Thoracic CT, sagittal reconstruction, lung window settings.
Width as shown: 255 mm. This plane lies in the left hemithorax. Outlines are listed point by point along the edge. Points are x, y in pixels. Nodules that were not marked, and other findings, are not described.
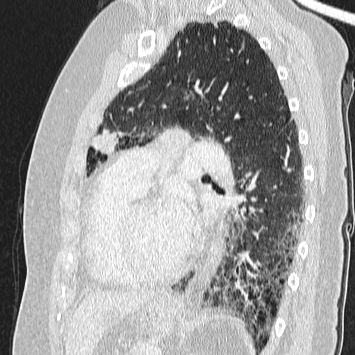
This plane shows a solid nodule of about 2.2 x 1.8 cm in the left lung, anterior. Its outline runs through 105,129 99,135 95,136 92,139 91,144 94,149 98,149 101,152 109,154 113,151 115,145 117,144 119,134 118,132 112,132 109,129.